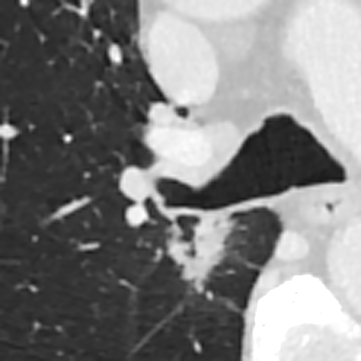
Chest CT, magnified transverse slice, lung window settings.
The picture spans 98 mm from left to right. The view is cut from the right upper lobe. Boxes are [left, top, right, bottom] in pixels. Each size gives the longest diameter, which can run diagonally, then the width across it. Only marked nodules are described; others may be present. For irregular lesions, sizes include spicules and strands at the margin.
{"findings": "This slice shows an irregular nodule or cluster of touching nodules of about 19 by 11 mm in the right upper lobe.", "position": "It lies within [175, 215, 226, 276]."}